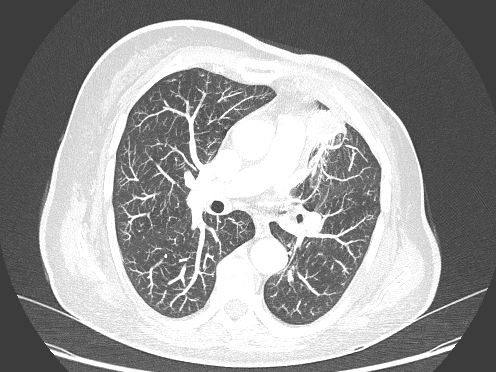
CT of the chest, contrast-enhanced, axial maximum intensity projection, 10 mm slab, lung window settings.
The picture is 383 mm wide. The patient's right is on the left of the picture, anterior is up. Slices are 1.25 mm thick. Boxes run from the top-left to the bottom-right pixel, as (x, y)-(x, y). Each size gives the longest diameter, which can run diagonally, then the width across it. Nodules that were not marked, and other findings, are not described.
Description: This projection shows a solid mass of about 3.6 x 3.3 cm in the left lung, anterior. Its bounding box is (307, 106)-(345, 146).
Impression: Left lung: solid mass, 3.6 cm.